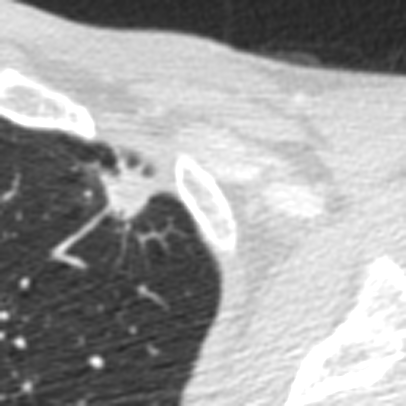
CT of the chest, axial image, magnified, lung window.
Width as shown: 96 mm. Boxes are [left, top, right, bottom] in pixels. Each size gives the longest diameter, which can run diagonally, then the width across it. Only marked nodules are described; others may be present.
On this image: Solid nodule in the lung, about 1.6 x 1.4 cm. It is of uniform soft-tissue density and hides the vessels within it. Its bounding box is [101, 164, 166, 222].